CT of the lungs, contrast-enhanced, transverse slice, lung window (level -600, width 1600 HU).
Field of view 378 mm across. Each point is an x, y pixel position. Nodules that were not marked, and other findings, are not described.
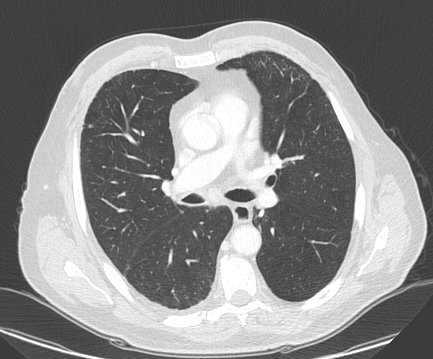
Description: Nodule in the right mid lung, anterior, subpleural, about 0.3 x 0.2 cm. It lies about 4 mm from the chest wall pleura. Location on the image: (89, 125).
Impression: Mid zone of the right lung: nodule, mean diameter 0.3 cm.